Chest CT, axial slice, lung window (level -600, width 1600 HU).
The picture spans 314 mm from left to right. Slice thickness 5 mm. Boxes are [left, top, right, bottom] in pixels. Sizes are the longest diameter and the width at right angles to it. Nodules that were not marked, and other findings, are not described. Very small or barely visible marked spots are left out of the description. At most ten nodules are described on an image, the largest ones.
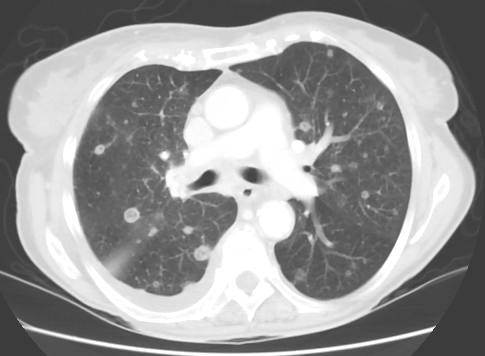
{"findings": "This slice shows many nodules. (1) Nodule, 9 by 6 mm, in the right mid lung, within [95, 144, 104, 155]. (2) Irregular nodule or cluster of touching nodules, 8 by 6 mm, in the mid zone of the right lung, anterior, close to the pleura, within [106, 115, 116, 125]. (3) Nodule, 10 by 9 mm, in the right mid lung, away from the chest wall, within [124, 209, 139, 222]. (4) 8 by 5 mm nodule in the mid zone of the right lung, posterior, surrounded by aerated lung, within [148, 227, 157, 236]. (5) 8 by 6 mm nodule in the right mid lung, surrounded by aerated lung, within [182, 226, 193, 234]. (6) Nodule, 13 by 11 mm, in the right mid lung, posteriorly, against the mediastinum or hilum, within [194, 245, 211, 261]. (7) 11 by 8 mm nodule in the mid zone of the left lung, posteriorly, abutting the mediastinal or hilar structures, within [293, 269, 306, 284]. (8) 8 by 6 mm nodule in the mid zone of the left lung, within [299, 123, 310, 130]. (9) Nodule, 6 mm, in the left mid lung, posterior, subpleural, within [345, 269, 352, 277]. (10) Nodule, 6 mm, in the left mid zone, away from the chest wall, within [361, 191, 369, 200]."}